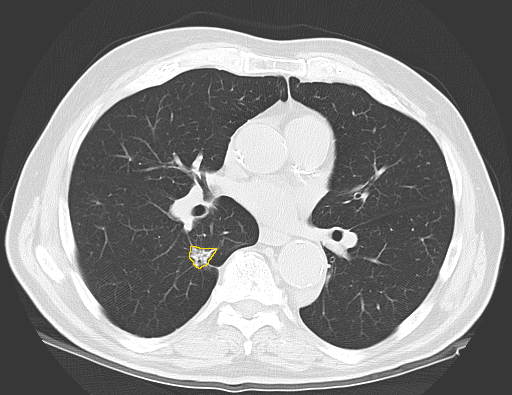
CT of the lungs, axial slice at the level of the middle lung zones, lung window (level -600, width 1500 HU).
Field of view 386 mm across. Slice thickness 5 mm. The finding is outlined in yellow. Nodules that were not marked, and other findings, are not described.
- Findings: This slice shows a lung nodule of about 20 x 17 mm in the right mid lung.
- Impression: 20 mm lung nodule in the mid zone of the right lung.